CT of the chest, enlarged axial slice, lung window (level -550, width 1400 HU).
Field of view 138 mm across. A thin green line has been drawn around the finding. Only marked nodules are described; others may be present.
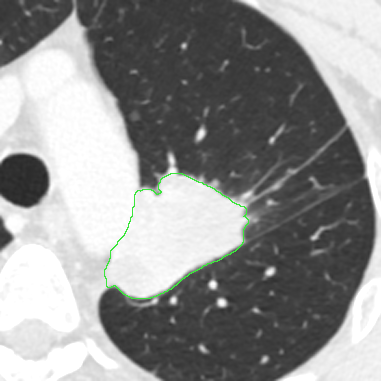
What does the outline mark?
A solid mass is seen in the lung, against the mediastinum or hilum; it measures about 5.7 x 3.6 cm on this slice.